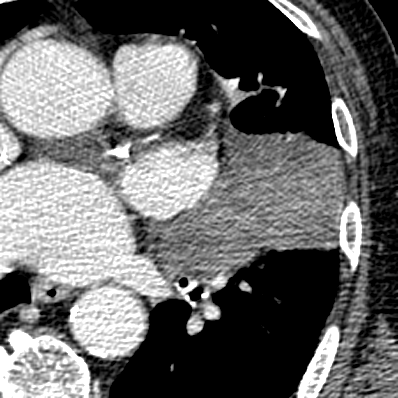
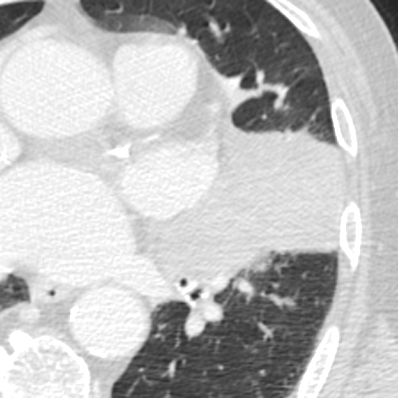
CT of the chest, enlarged transverse slice, mediastinal window, then lung window.
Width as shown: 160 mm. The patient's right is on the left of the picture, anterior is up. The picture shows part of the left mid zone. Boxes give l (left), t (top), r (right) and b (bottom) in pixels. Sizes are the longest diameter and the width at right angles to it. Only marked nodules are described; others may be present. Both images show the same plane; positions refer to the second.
Lobulated or irregular solid mass in the mid zone of the left lung, about 86 by 66 mm. It is dense throughout, with no ground-glass part. It is of soft-tissue attenuation, about 50 HU. It lies within l=150, t=122, r=346, b=282.